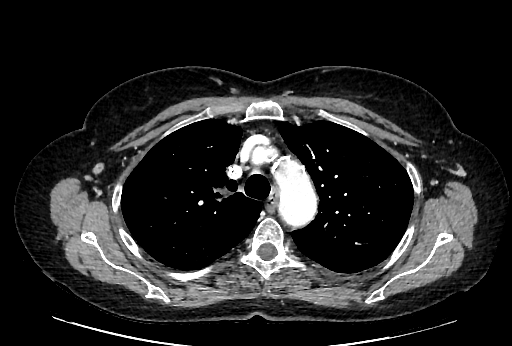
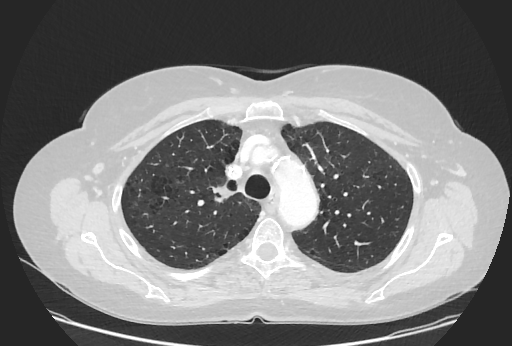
Chest CT, axial slice, shown in a soft-tissue window and a lung window.
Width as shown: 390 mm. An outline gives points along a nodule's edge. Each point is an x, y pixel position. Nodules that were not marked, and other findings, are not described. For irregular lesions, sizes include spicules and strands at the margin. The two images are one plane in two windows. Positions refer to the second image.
On this image: There is a lobulated or irregular solid lung nodule in the right upper lobe, measuring about 19 x 13 mm. It is of uniform soft-tissue density and hides the vessels within it. Its edge follows 212,189 215,194 219,193 221,197 220,198 215,196 215,202 217,203 223,203 225,199 236,192 232,192 225,187 218,187.
IMPRESSION: Solid lung nodule in the right upper lobe, 19 mm.